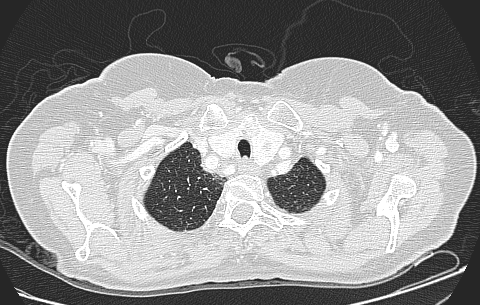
CT of the chest, series of seven axial images, cranial to caudal, lung window settings.
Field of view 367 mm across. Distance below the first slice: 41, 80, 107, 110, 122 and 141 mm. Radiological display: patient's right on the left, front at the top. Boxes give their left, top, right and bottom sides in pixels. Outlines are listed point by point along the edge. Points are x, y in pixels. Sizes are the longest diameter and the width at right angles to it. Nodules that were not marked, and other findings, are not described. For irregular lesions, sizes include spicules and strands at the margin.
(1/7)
No nodule is marked on this slice.
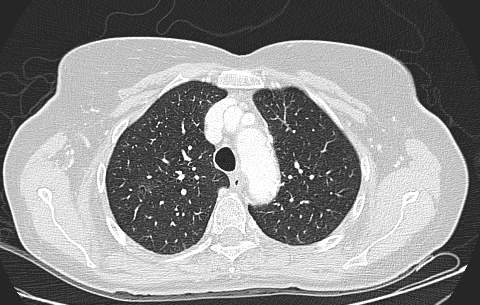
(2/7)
No marked nodule on this slice.
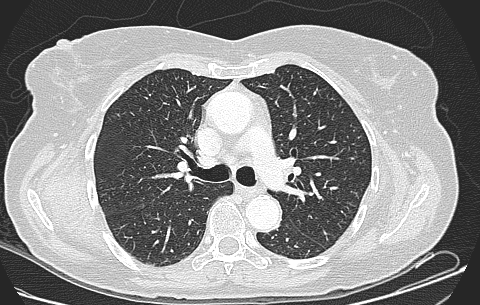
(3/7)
No nodule is recorded at this level.
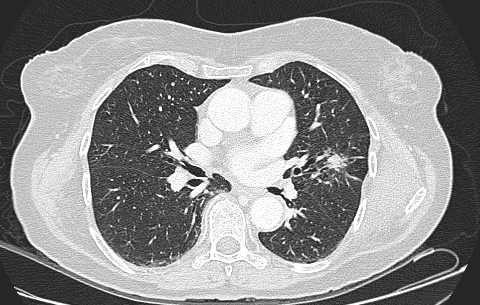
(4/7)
A solid mass is seen in the left mid lung; it measures about 1.6 x 1.3 cm on this slice. Its outline runs through (335, 154) (328, 159) (328, 161) (333, 164) (326, 165) (338, 170) (335, 167) (340, 166) (337, 164) (339, 163) (338, 160) (340, 159) (341, 161) (346, 158) (341, 159).
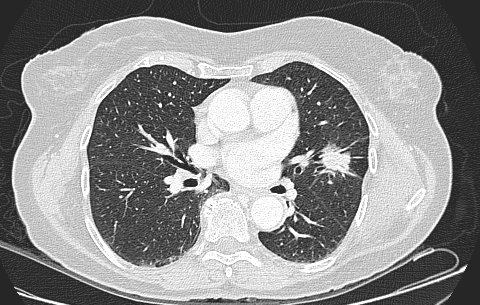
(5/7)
There is a solid mass in the mid zone of the left lung, measuring about 2.5 x 1.9 cm. Position: left=321, top=147, right=349, bottom=172.
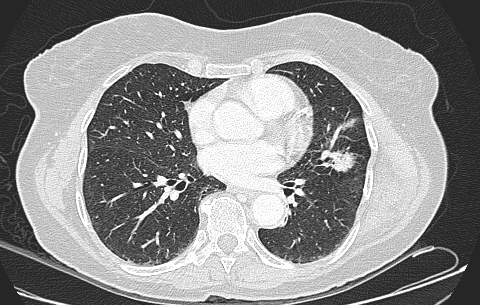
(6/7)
Solid mass in the left mid zone, about 1.8 x 1.6 cm. Its bounding box is left=331, top=152, right=352, bottom=170.
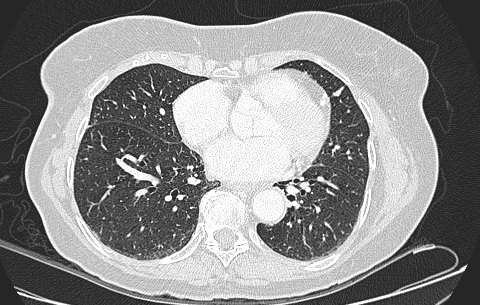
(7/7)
No nodule is marked on this slice.
Summary: Solid mass in the left mid zone, up to 2.5 cm on these images.